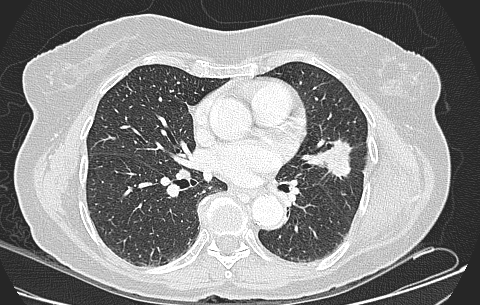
CT of the lungs, whole-chest slice followed by magnified views.
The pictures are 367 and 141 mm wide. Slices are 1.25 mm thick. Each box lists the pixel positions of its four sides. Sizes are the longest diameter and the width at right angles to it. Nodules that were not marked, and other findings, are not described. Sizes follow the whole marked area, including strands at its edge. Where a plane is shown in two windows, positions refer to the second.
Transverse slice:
An irregular solid mass is seen in the left mid lung, subpleural; it measures about 3.6 x 2.9 cm on this slice. Its bounding box is left=306, top=140, right=351, bottom=178.
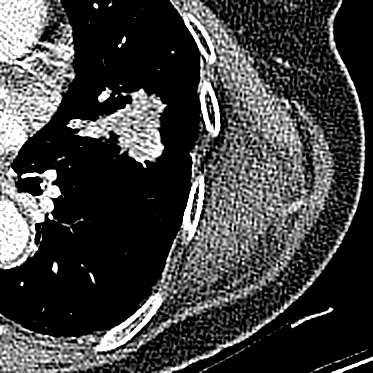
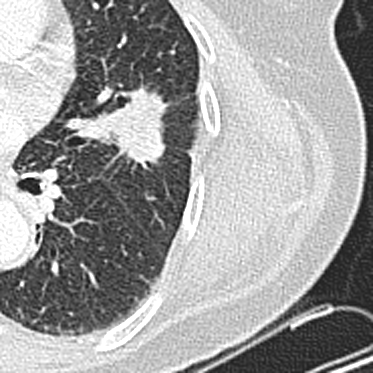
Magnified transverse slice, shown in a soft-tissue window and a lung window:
This slice shows an irregular solid mass of about 3.6 x 2.9 cm in the lung, peripheral. It is of uniform soft-tissue density and hides the vessels within it. It lies about 10 mm from the chest wall pleura. Location on the image: left=76, top=89, right=165, bottom=166.
IMPRESSION: Solid mass in the left mid zone, up to 3.6 cm on these images.